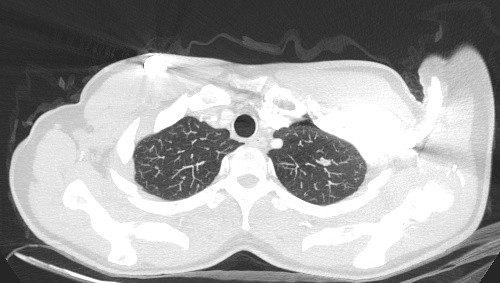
Chest CT with intravenous contrast, 10 mm axial MIP, lung window (level -500, width 1500 HU).
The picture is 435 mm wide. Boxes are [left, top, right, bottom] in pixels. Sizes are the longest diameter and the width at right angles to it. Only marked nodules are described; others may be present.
Solid nodule in the left upper lobe, about 12 by 10 mm. It lies within [318, 157, 331, 166].